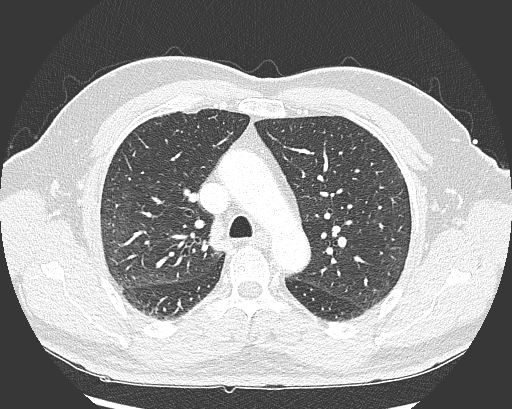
CT of the chest with intravenous contrast, series of seven axial images, cranial to caudal, lung window.
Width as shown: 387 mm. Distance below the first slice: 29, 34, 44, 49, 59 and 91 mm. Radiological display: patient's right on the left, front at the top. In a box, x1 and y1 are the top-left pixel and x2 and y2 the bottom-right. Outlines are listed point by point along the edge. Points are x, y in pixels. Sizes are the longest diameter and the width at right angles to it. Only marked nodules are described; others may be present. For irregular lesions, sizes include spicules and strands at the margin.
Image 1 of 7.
No nodule is marked on this slice.
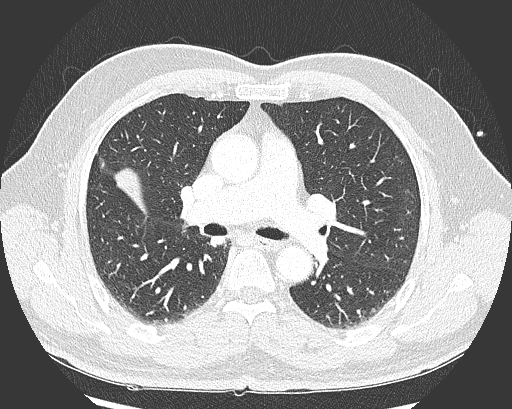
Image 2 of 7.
There is a solid mass in the mid zone of the right lung, measuring about 32 by 15 mm. This slice passes near its upper edge. Its outline runs through 123,170 116,175 118,185 124,188 138,203 137,204 142,207 140,205 142,204 138,199 138,186 135,180 135,175 127,169 125,171.
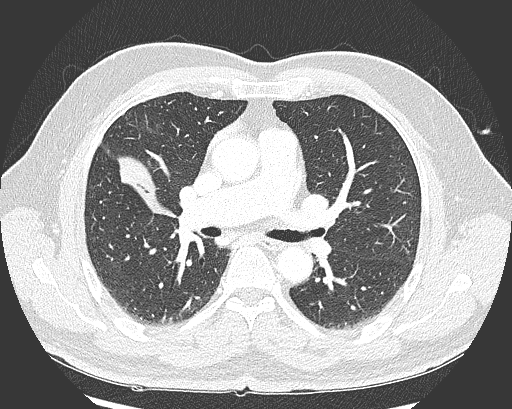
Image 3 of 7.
At this level it is about 61 by 20 mm. Outline: 119,159 121,180 132,184 154,212 162,212 174,217 175,215 161,210 158,204 152,201 155,200 152,188 154,186 146,169 130,158.
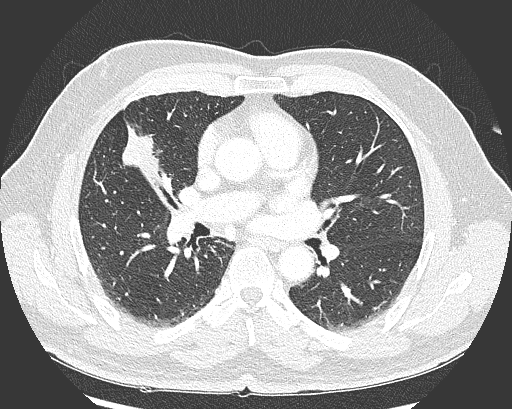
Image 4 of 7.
About 72 by 27 mm here. It is dense throughout, with no ground-glass part. Outline: 127,125 129,140 123,153 125,164 137,164 163,202 173,208 149,177 155,176 161,183 156,172 158,159 150,153 153,152 151,138 137,137.
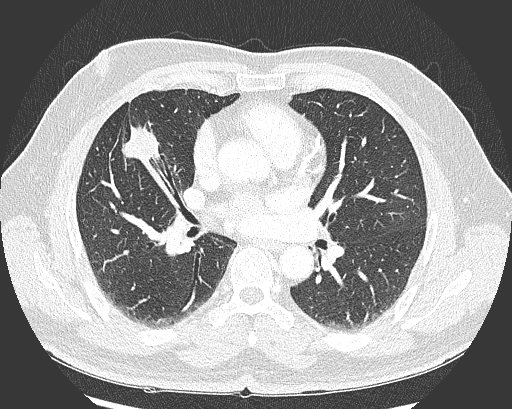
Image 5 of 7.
The mass measures about 71 by 27 mm here. Its bounding box is x1=122 y1=126 x2=178 y2=208.
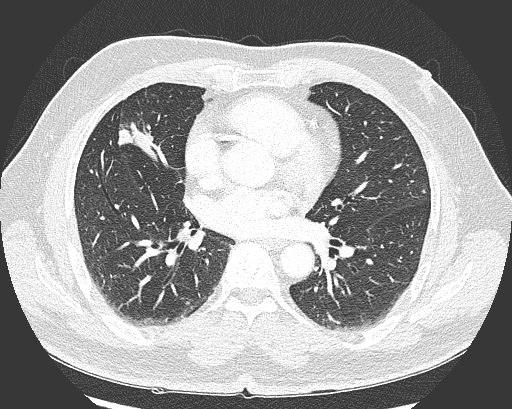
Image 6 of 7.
The mass measures about 34 by 20 mm here. It is larger on the slices above. Its edge follows 119,131 119,144 131,142 134,137 136,143 155,158 149,148 152,140 149,134 139,132 133,123 131,127 135,131 131,138 128,131.
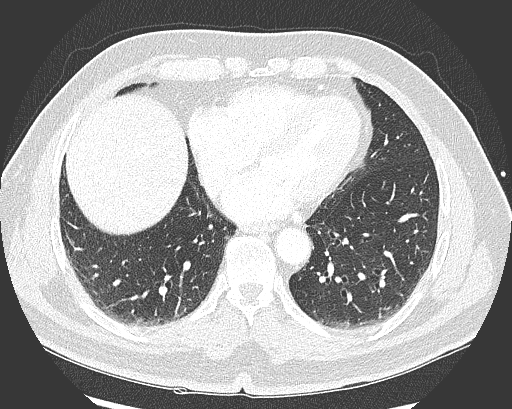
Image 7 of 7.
No nodule is marked on this slice.
Summary: Solid mass in the right mid lung, up to 72 mm on these images.